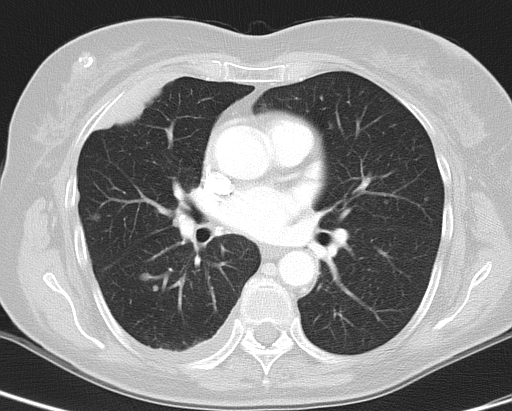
Thoracic CT, transverse slice, lung window.
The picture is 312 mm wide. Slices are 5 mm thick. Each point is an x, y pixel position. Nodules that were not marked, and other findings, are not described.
Findings: There are three pulmonary lesions on this slice. (1) 64 x 18 mm band-like opacity in the right lung, anterior, in contact with the chest wall pleura, at (126, 110). (2) 7 x 4 mm nodule in the right mid zone, posteriorly, at (145, 277). (3) Nodule, 4 mm, in the right lung, posteriorly, away from the chest wall, at (156, 289).
Impression: Multiple pulmonary lesions in the right lung, up to 64 mm here.